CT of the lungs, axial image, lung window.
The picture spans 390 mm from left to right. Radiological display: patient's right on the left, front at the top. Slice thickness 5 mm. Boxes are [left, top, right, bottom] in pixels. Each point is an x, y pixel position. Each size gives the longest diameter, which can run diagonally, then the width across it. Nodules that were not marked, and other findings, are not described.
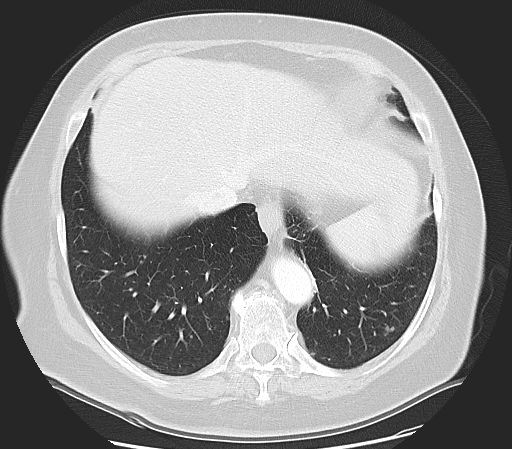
Findings: This slice shows at least three nodules. (1) Nodule, 0.3 x 0.3 cm, in the right lower zone, posterior, away from the chest wall, at (192, 337). (2) 0.4 x 0.3 cm nodule in the left lower lung, posteriorly, at (313, 354). (3) Irregular nodule or cluster of touching nodules, 0.6 x 0.6 cm, in the left lower lung, posterior, peripheral, within [386, 326, 394, 332].
Conclusion: Multiple pulmonary nodules in both lungs, up to 0.6 cm here.